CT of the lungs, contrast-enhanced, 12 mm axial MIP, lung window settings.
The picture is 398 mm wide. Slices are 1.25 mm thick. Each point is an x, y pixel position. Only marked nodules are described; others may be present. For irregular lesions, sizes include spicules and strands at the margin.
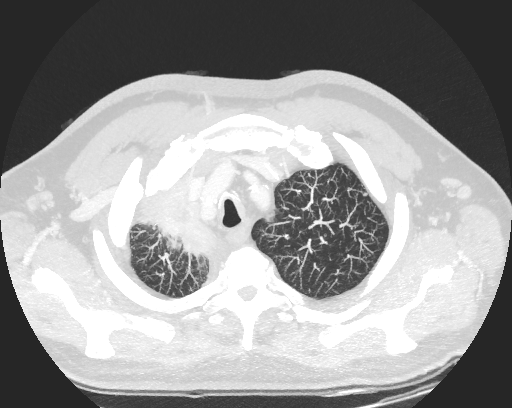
An irregular solid mass is seen in the right upper lobe, anteriorly; it measures about 81 by 60 mm on this projection. It lies at (162, 202).